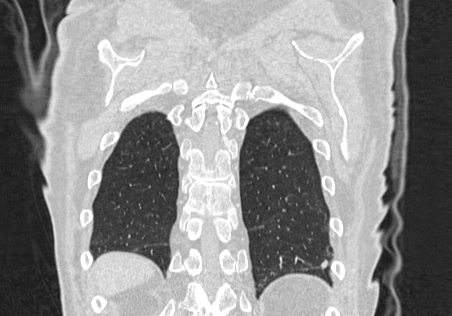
Chest CT, contrast-enhanced, coronal reconstruction, lung window (level -450, width 1500 HU).
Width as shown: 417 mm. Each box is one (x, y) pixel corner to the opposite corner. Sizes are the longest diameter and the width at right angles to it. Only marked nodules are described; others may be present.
FINDINGS: Solid pulmonary nodule in the left lower lobe, about 8 x 5 mm. Location on the image: (322, 260) to (328, 267).
Conclusion: Left lower lobe: solid pulmonary nodule, 8 mm.